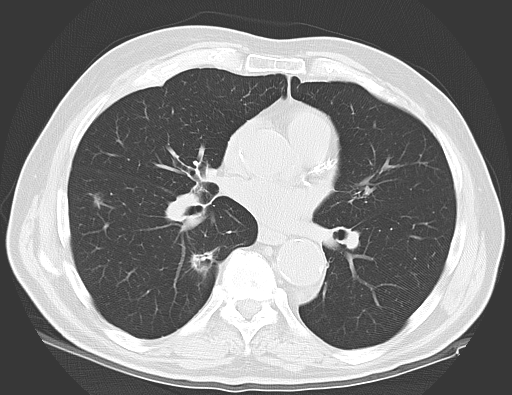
CT of the chest, transverse slice, lung window.
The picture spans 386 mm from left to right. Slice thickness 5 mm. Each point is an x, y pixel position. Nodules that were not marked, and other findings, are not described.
{"findings": "A nodule is seen in the right mid zone; it measures about 20 x 17 mm on this slice.", "appearance": "It contains a lucency, either an air bronchogram or cavitation.", "position": "(203, 262).", "impression": "Nodule in the right mid lung, 20 mm."}